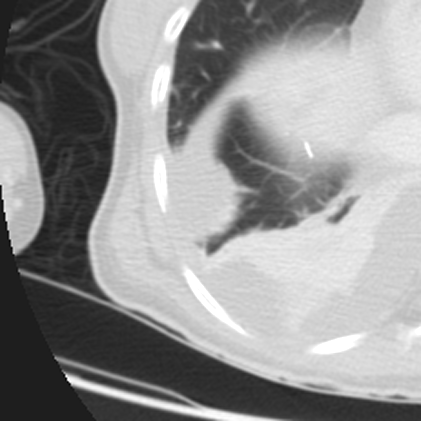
Chest CT, transverse slice, magnified, lung window.
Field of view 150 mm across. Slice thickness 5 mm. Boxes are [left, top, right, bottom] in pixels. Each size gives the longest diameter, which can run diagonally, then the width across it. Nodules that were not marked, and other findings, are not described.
{"findings": "This slice shows a solid lesion of about 38 x 21 mm in the lung.", "position": "Its bounding box is [173, 145, 239, 249]."}